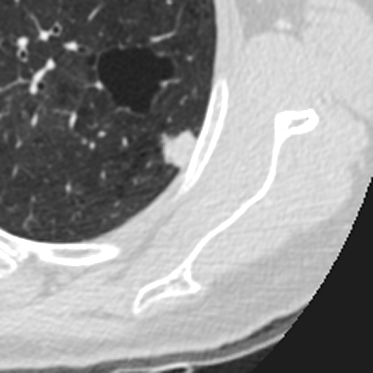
CT of the chest, series of six magnified axial images, cranial to caudal, lung window.
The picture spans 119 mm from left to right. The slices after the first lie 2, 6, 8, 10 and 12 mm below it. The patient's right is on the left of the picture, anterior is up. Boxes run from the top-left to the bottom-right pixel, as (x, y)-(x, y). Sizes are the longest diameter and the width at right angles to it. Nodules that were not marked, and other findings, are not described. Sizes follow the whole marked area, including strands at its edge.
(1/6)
Solid nodule in the lung, about 1.2 x 1.1 cm. Its bounding box is (164, 132)-(195, 168).
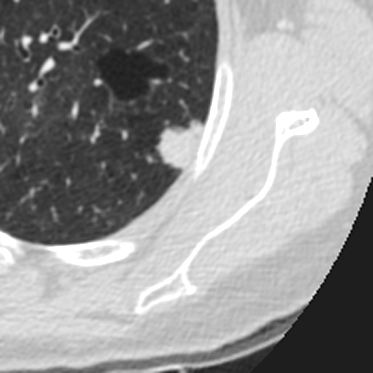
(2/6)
Solid nodule in the lung, about 1.7 x 1.4 cm. Position: (158, 122)-(204, 169).
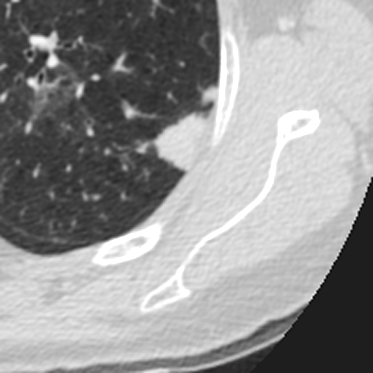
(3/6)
This slice shows an irregular nodule or cluster of touching nodules of about 2.8 x 1.4 cm in the lung, in contact with the chest wall pleura. It is of uniform soft-tissue density and hides the vessels within it. Location on the image: (156, 89)-(218, 170).
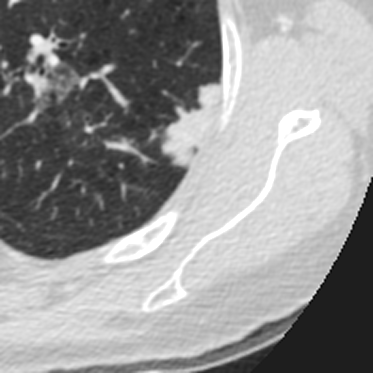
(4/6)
This slice shows an irregular nodule or cluster of touching nodules of about 2.8 x 1.3 cm in the lung, in contact with the chest wall pleura. Its bounding box is (166, 85)-(219, 165).
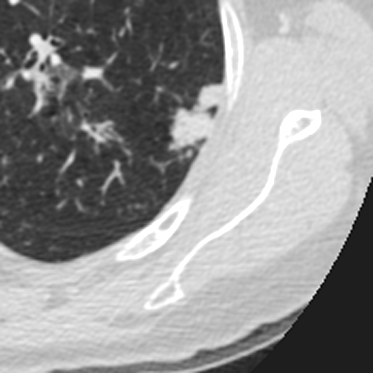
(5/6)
An irregularly shaped solid nodule is seen in the lung, abutting the pleura; it measures about 2.6 x 1.3 cm on this slice. Position: (170, 86)-(223, 148).
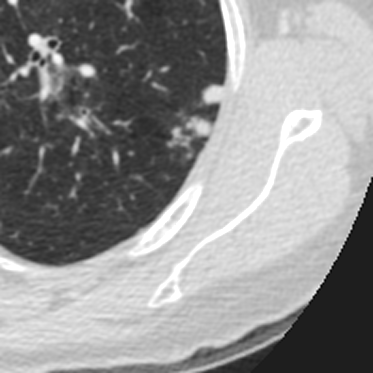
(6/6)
There is a solid nodule in the lung, measuring about 0.7 x 0.6 cm. It lies within (204, 87)-(223, 103).
Conclusion: Solid nodule in the lung, up to 2.8 cm on these images.